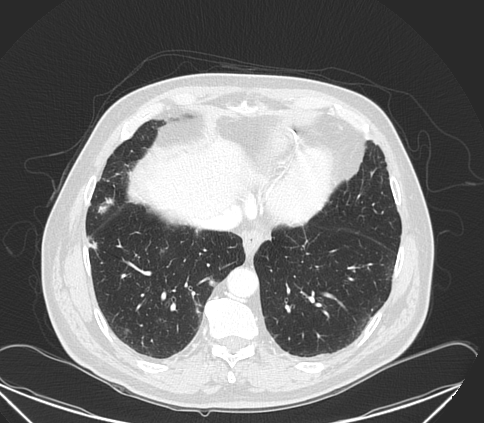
CT of the lungs, series of six axial images, cranial to caudal, lung window.
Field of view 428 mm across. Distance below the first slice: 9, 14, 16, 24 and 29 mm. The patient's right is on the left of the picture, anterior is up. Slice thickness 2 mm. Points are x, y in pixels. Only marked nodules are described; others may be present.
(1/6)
There are four pulmonary nodules on this slice. (1) Nodule, 6 mm, in the right lower lung, at (95, 246). (2) Nodule, 7 by 5 mm, in the right lower zone, subpleural, at (102, 209). (3) Nodule, 7 mm, in the lower zone of the right lung, peripheral, at (110, 201). (4) Nodule, 7 mm, in the right lower lung, at (212, 283).
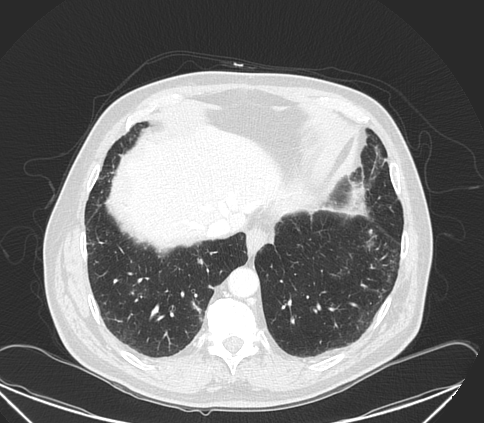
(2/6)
A nodule is seen in the left lower lung, surrounded by aerated lung; it measures about 5 mm on this slice. Position: (371, 231).
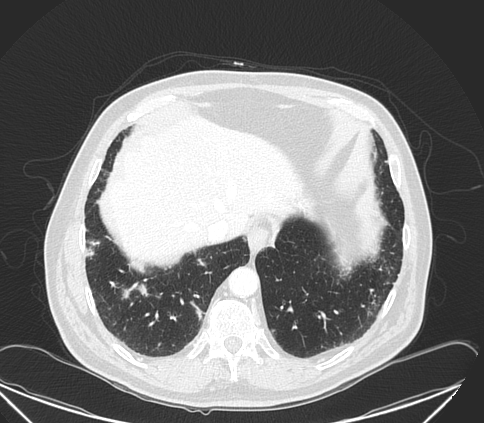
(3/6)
This slice shows five pulmonary nodules. (1) 7 mm nodule in the right lower zone, in contact with the chest wall pleura, at (90, 251). (2) Nodule, 5 by 3 mm, in the right lower lung, close to the pleura, at (92, 243). (3) 7 mm nodule in the right lower lung, posteriorly, away from the chest wall, at (126, 294). (4) 8 mm nodule in the right lower zone, away from the chest wall, at (142, 289). (5) 8 by 5 mm nodule in the right lower lung, posterior, at (199, 313).
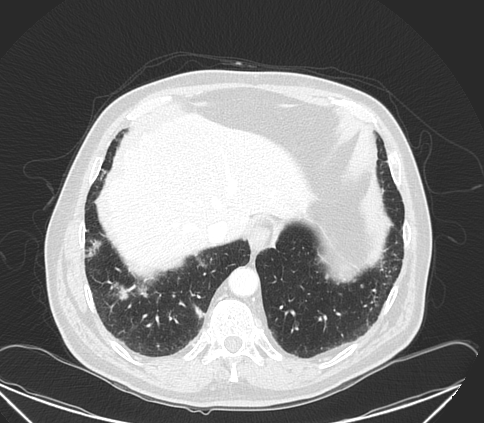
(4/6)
There are two pulmonary nodules on this slice. (1) 9 by 7 mm nodule in the lower zone of the right lung, posterior, surrounded by aerated lung, at (124, 295). (2) 12 by 5 mm nodule in the right lower zone, posterior, at (199, 311).
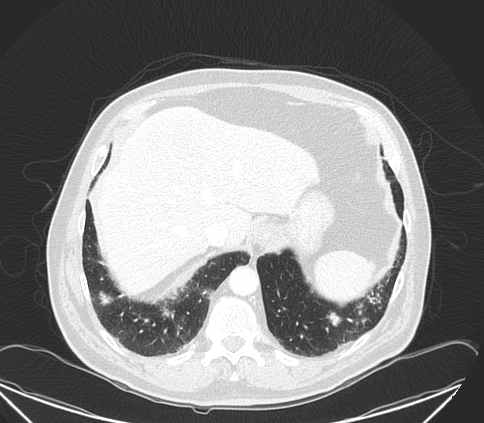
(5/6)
Two nodules are seen on this slice. (1) Nodule, 7 mm, in the right lower zone, posteriorly, at (166, 313). (2) Solid nodule, 14 by 10 mm, in the left lower lobe, posterior, at (335, 319).
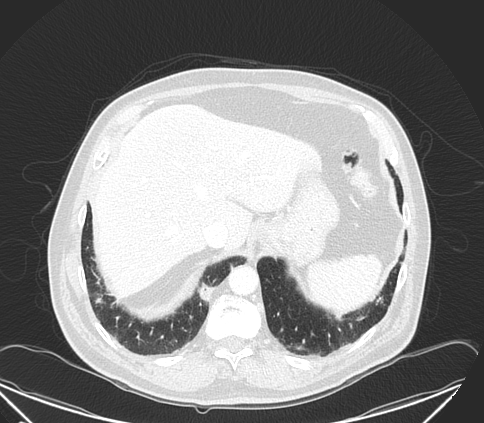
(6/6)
There is a solid nodule in the right lower lobe, measuring about 17 by 16 mm. It is of uniform soft-tissue density and hides the vessels within it. Location on the image: (206, 292).
Impression: These slices show multiple nodules in both lungs.